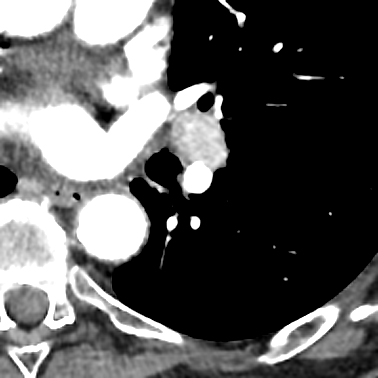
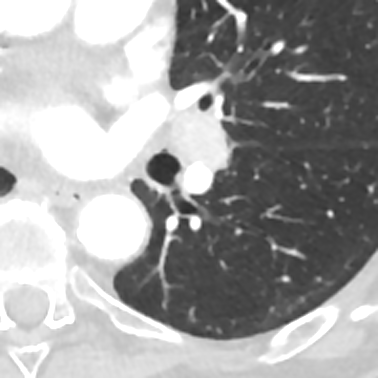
Chest CT, magnified transverse slice, shown in a soft-tissue window and a lung window.
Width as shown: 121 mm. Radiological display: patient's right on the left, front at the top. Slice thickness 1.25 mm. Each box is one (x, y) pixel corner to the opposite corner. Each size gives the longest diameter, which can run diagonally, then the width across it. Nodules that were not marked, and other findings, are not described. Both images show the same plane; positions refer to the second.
On this image: There is a solid lesion in the lung, against the mediastinum or hilum, measuring about 2.2 x 1.8 cm. Its bounding box is (170, 109) to (228, 172).
Impression: 2.2 cm solid lesion in the lung.